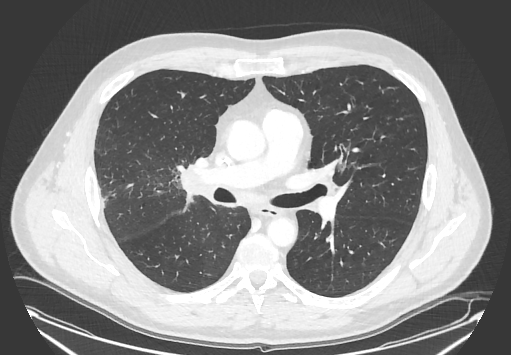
Thoracic CT, contrast-enhanced, transverse slice, lung window (level -600, width 1500 HU).
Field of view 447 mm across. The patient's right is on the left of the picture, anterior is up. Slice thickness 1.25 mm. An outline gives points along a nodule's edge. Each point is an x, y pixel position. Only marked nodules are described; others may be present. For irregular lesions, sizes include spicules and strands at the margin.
- Findings: A solid lung mass is seen in the right lung; it measures about 33 by 17 mm on this slice.
- Position: 184,172 182,181 185,187 190,192 202,194 210,199 212,188 204,186 198,182 197,176 192,171 192,167.